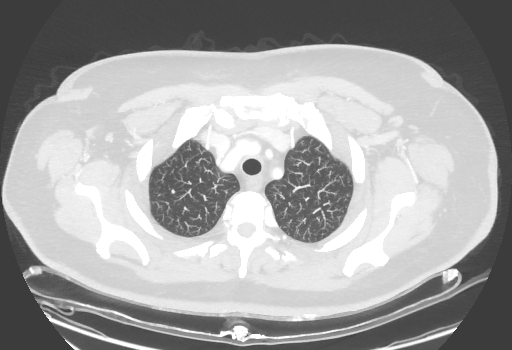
CT of the lungs, axial MIP over 9 mm, lung window (level -600, width 1600 HU).
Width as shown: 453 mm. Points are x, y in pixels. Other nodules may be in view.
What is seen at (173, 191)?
Nodule in the right upper lobe, about 0.5 x 0.4 cm.